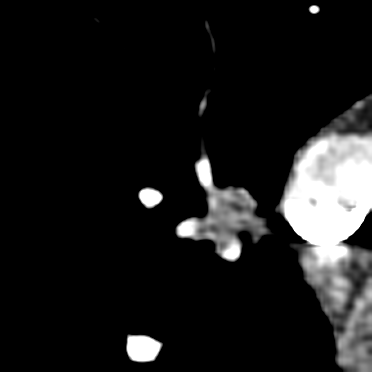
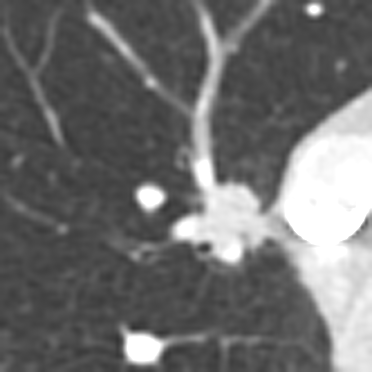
CT of the chest, several views of one nodule.
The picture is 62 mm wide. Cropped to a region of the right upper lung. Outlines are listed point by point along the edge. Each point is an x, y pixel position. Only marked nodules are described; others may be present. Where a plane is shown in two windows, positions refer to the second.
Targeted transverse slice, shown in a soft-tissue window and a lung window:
Solid nodule in the right upper zone, against the mediastinum or hilum, about 13 x 11 mm. It is of uniform soft-tissue density and hides the vessels within it. Outline: 217,184 202,213 211,243 243,241 258,249 268,234 268,214 248,184.
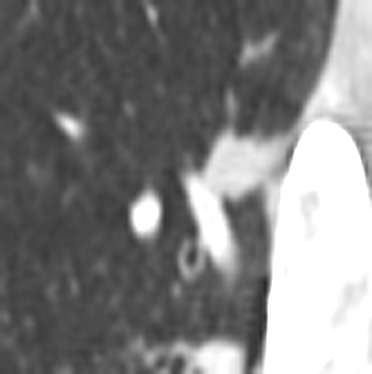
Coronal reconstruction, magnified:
The nodule measures about 13 x 11 mm here. Its outline runs through 231,127 217,139 206,177 238,204 253,181 267,177 270,156 258,140 246,139.
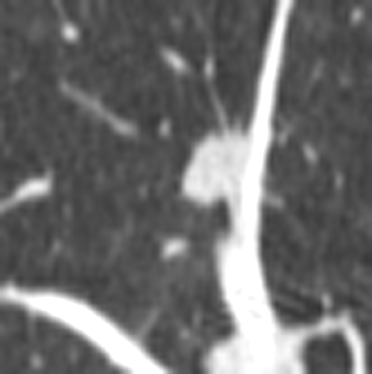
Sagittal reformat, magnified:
About 15 x 10 mm here. Outline: 243,127 218,127 195,144 185,186 194,203 215,204 220,189 248,168 251,138.
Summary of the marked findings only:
Solid nodule in the right upper lung. It is 13 x 11 mm at its widest and spans 13 mm craniocaudally.